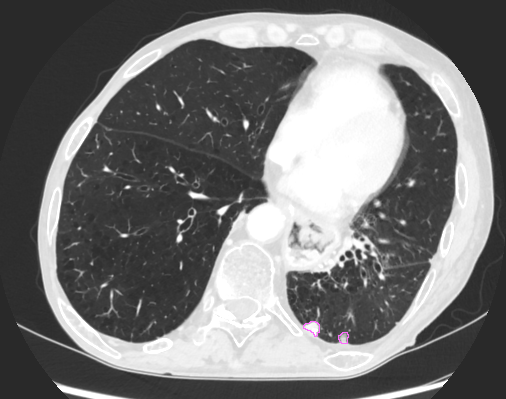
Thoracic CT, axial image, lung window (level -550, width 1400 HU).
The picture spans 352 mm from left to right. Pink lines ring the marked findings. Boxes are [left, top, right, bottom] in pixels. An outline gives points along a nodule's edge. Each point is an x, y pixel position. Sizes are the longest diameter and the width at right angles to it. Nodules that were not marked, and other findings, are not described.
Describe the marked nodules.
This slice shows two pulmonary nodules. (1) Solid nodule, 11 by 9 mm, in the left lung, posterior, outline 306,324 304,327 313,331 315,335 318,331 318,325 314,322. (2) 7 mm solid nodule in the left lung, posteriorly, against the costal pleura, within [339, 333, 347, 342].